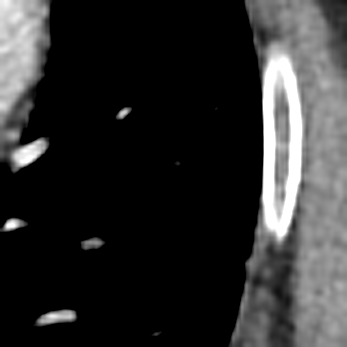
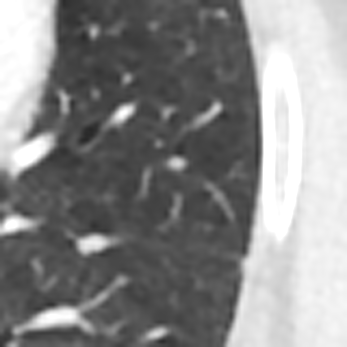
Chest CT, one lesion in several planes.
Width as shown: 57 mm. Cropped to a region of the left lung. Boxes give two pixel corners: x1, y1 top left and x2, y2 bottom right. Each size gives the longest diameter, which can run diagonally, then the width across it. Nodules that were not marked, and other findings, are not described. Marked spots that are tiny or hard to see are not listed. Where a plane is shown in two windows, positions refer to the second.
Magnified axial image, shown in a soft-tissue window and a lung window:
Lesion in the left lung, away from the chest wall, about 5 mm. Location on the image: x1=78 y1=234 x2=111 y2=255.
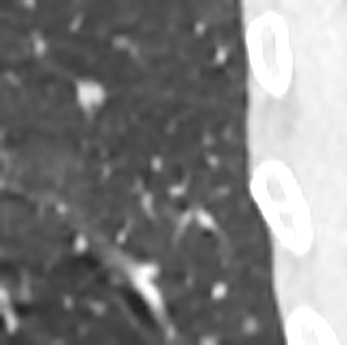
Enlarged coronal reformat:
An oval lesion is seen in the left lung; it measures about 7 x 5 mm on this plane. Position: x1=78 y1=79 x2=107 y2=120.
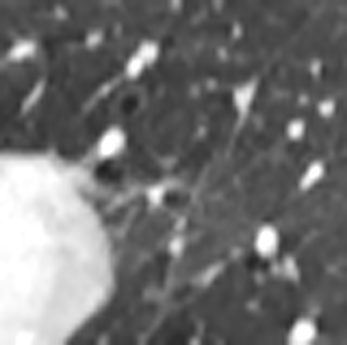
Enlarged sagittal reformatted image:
This plane shows a lesion of about 7 x 3 mm in the left lung. Position: x1=237 y1=79 x2=259 y2=120.
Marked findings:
Lesion in the left lung. It measures 5 mm on its widest slice and 7 mm from top to bottom, volume about 75 mm³.